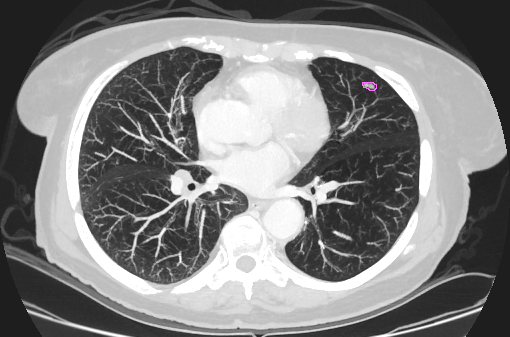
Thoracic CT with intravenous contrast, 10 mm axial MIP, lung window settings.
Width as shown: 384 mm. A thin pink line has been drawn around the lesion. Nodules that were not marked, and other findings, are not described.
This projection shows a nodule of about 1.0 x 0.5 cm in the left lung, anterior.